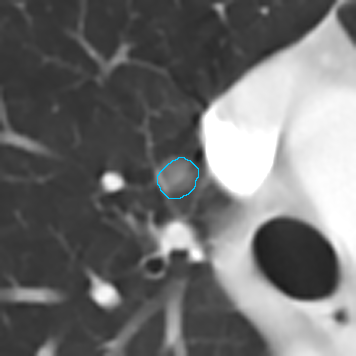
CT of the lungs, targeted axial image, lung window.
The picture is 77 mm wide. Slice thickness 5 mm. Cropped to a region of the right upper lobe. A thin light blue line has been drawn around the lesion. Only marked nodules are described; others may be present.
On this image: There is a pulmonary nodule in the right upper lobe, measuring about 0.9 x 0.8 cm.